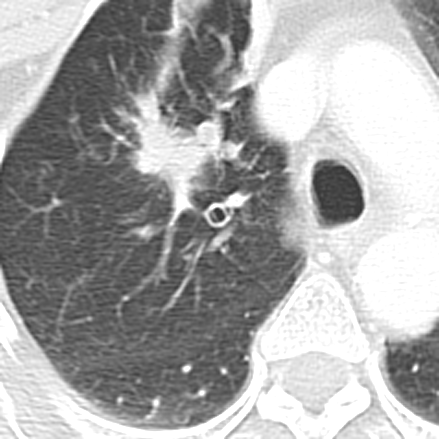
CT of the chest, magnified axial slice, lung window settings.
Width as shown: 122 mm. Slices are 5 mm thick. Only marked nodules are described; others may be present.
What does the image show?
A solid mass is seen in the lung; it measures about 23 x 21 mm on this slice.